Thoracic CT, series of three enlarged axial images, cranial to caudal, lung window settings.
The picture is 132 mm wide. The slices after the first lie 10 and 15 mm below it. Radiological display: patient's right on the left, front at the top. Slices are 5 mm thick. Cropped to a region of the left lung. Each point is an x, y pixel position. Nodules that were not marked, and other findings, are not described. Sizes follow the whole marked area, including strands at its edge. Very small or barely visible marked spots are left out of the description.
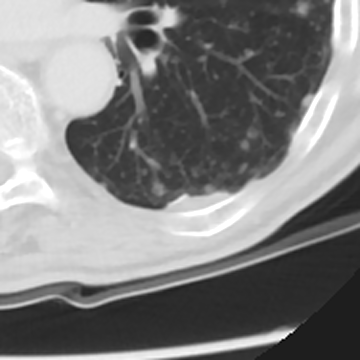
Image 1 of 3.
This slice shows at least three nodules. (1) 0.6 x 0.4 cm pulmonary nodule in the left lung, at (157, 190). (2) 2.6 x 0.8 cm elongated opacity in the left lung, at (208, 198). (3) Pulmonary nodule, 0.8 x 0.4 cm, in the left lung, at (308, 104).
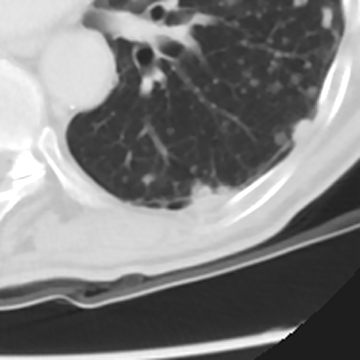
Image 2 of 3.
This slice shows at least seven nodules. (1) Pulmonary nodule, 0.6 x 0.5 cm, in the left lung, at (149, 180). (2) 1.6 x 1.1 cm solid lesion in the left lung, at (202, 192). (3) Pulmonary nodule, 0.6 x 0.4 cm, in the left lung, at (277, 87). (4) 1.5 x 0.9 cm cluster of touching nodules or irregular nodule in the left lung, at (300, 125). (5) Pulmonary nodule, 0.6 x 0.5 cm, in the left lung, against the costal pleura, at (296, 80). (6) Pulmonary nodule, 0.6 x 0.4 cm, in the left lung, against the costal pleura, at (310, 92). (7) 1.0 x 0.6 cm pulmonary nodule in the left lung, at (327, 13).
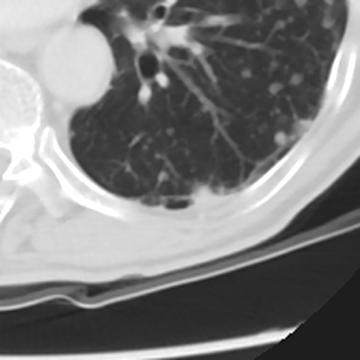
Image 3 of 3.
At least six nodules are seen on this slice. (1) 0.4 x 0.3 cm pulmonary nodule in the left lung, peripheral, at (162, 174). (2) Solid lesion, 1.4 x 0.9 cm, in the left lung, at (208, 195). (3) 0.4 x 0.4 cm pulmonary nodule in the left lung, surrounded by aerated lung, at (247, 73). (4) Pulmonary nodule, 0.6 x 0.4 cm, in the left lung, at (274, 90). (5) Pulmonary nodule, 0.9 x 0.5 cm, in the left lung, surrounded by aerated lung, at (283, 24). (6) Pulmonary nodule, 0.6 x 0.4 cm, in the left lung, at (297, 79).
IMPRESSION: Multiple pulmonary nodules in the left lung.